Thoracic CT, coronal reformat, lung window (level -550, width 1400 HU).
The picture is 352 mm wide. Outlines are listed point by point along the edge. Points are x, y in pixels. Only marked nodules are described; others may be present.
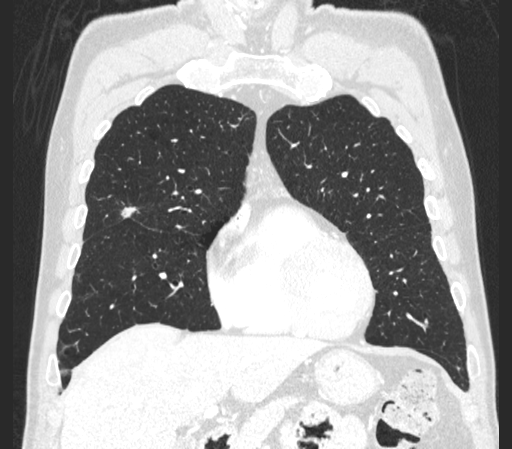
FINDINGS: Solid pulmonary nodule in the mid zone of the right lung, about 11 x 8 mm. It is of uniform soft-tissue density and hides the vessels within it. Outline: 136,208 128,208 126,206 122,211 122,214 126,217 129,217 132,214 134,214.